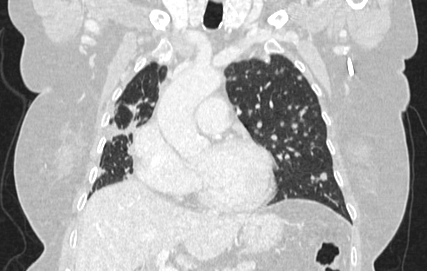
Chest CT, contrast-enhanced, coronal reformatted image, lung window.
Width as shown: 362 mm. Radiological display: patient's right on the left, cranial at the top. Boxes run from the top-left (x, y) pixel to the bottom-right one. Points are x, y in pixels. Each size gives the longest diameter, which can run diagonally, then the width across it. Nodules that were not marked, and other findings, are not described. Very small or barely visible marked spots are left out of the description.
Findings: This plane shows at least nine nodules. (1) 0.6 x 0.4 cm cluster of touching nodules or irregular nodule, within (229, 77) to (236, 80). (2) 0.4 x 0.2 cm pulmonary nodule in the mid zone of the left lung, at (250, 112). (3) Pulmonary nodule, 0.5 x 0.4 cm, in the lower zone of the left lung, at (280, 180). (4) 0.4 x 0.3 cm pulmonary nodule in the left upper lung, at (282, 69). (5) 0.4 x 0.4 cm pulmonary nodule in the mid zone of the left lung, at (281, 123). (6) Pulmonary nodule, 0.5 x 0.4 cm, in the left lung, at (290, 107). (7) Pulmonary nodule, 0.5 x 0.4 cm, in the left upper lung, at (299, 76). (8) 1.1 x 0.5 cm pulmonary nodule in the left mid zone, within (299, 106) to (307, 116). (9) 0.4 x 0.3 cm pulmonary nodule in the left lower zone, at (336, 201).
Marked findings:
Multiple pulmonary nodules, up to 1.1 cm here.